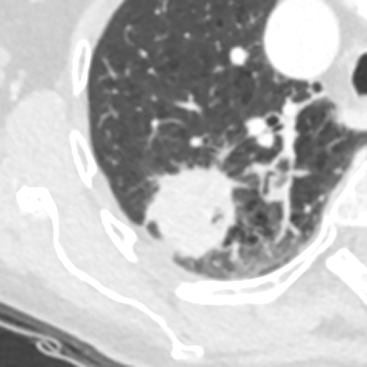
Chest CT, magnified transverse slice, lung window settings.
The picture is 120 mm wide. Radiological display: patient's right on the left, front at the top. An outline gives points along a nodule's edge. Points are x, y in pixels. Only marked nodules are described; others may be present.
Description: There is a solid mass in the lung, measuring about 32 by 30 mm. It is of uniform soft-tissue density and hides the vessels within it. Its outline runs through 213,169 180,171 160,177 158,195 146,215 146,221 156,226 167,247 185,258 198,260 204,254 220,249 235,225 235,206 230,194 236,183.
Conclusion: Solid mass in the lung, 32 mm. A lung mass over 3 cm is treated as cancer until proven otherwise and usually needs PET/CT and tissue sampling.